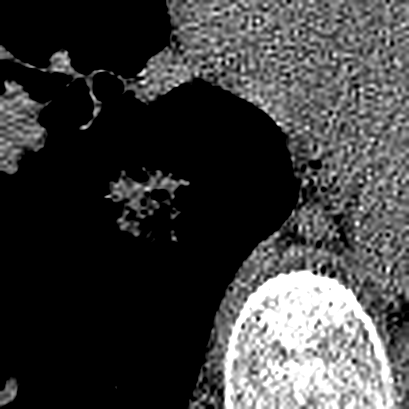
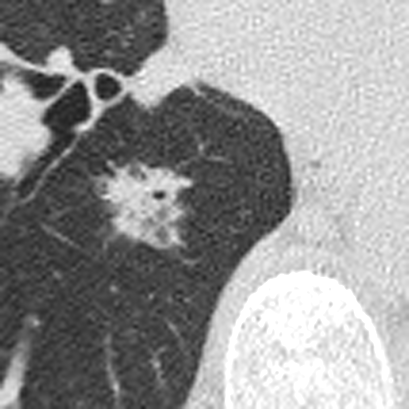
CT of the chest, several views of one lung nodule.
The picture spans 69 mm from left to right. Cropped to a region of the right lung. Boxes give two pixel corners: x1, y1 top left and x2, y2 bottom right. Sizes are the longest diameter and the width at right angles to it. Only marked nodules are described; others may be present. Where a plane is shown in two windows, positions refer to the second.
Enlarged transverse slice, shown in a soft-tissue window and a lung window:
Lung nodule in the right lung, surrounded by aerated lung, about 16 by 15 mm. Its bounding box is x1=103 y1=164 x2=182 y2=247.
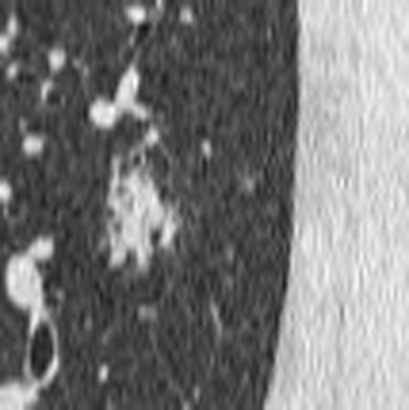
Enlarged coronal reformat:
At this level it is about 16 by 12 mm. Its bounding box is x1=102 y1=179 x2=182 y2=267.
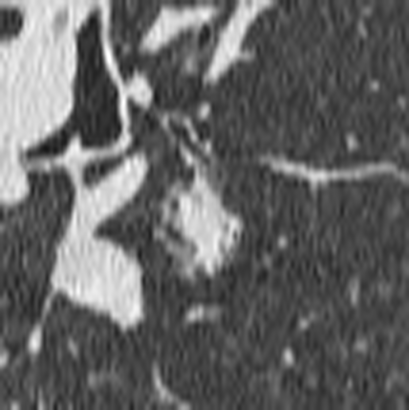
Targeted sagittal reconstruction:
About 16 by 13 mm here. Location on the image: x1=163 y1=179 x2=244 y2=275.
IMPRESSION: Lung nodule in the right lung. It measures 16 by 15 mm on its widest slice and 16 mm from top to bottom, volume about 1.2 mL.